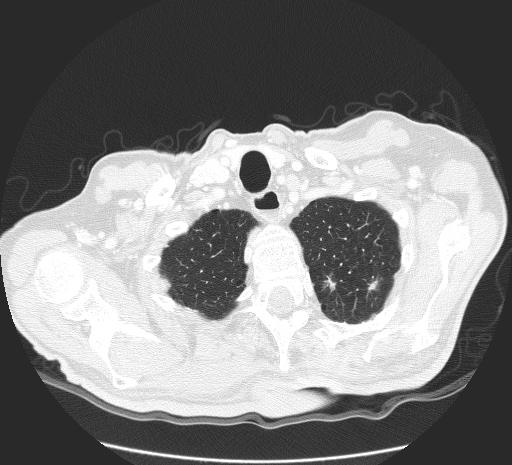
Thoracic CT with intravenous contrast, series of four axial images, cranial to caudal, lung window (level -550, width 1400 HU).
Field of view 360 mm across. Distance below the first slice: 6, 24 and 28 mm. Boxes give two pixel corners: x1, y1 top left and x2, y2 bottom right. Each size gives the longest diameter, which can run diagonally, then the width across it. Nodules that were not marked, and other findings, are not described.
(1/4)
This slice shows two pulmonary nodules. (1) 10 x 6 mm solid nodule in the left lung, posterior, within x1=327 y1=278 x2=336 y2=292. (2) 10 x 5 mm solid nodule in the left lung, posterior, within x1=367 y1=280 x2=378 y2=290.
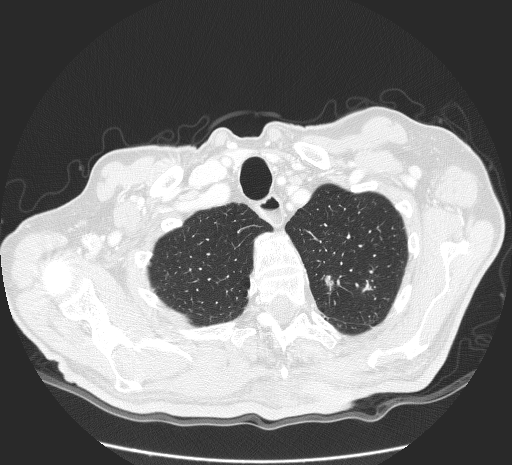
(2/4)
This slice shows two pulmonary nodules. (1) Solid nodule, 10 x 6 mm, in the left lung, posterior, within x1=325 y1=276 x2=334 y2=289. (2) Solid nodule, 8 x 6 mm, in the left lung, posteriorly, within x1=362 y1=282 x2=372 y2=291.
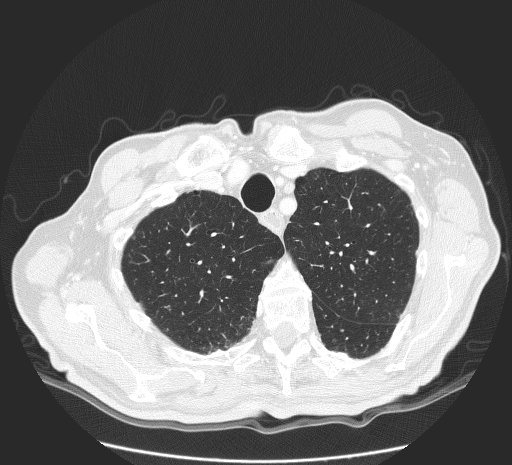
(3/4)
No nodule is recorded at this level.
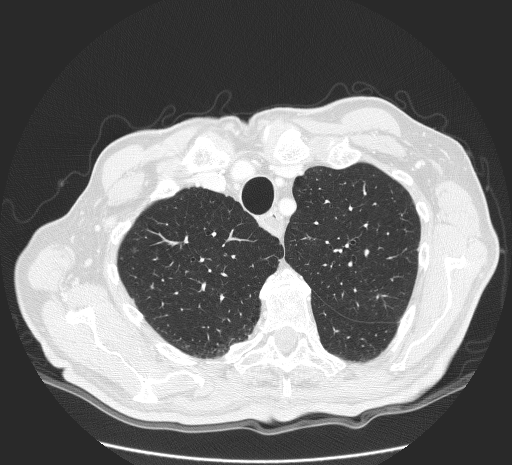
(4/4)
No nodule is marked on this slice.
Conclusion: Two nodules are seen on these slices in the left lung.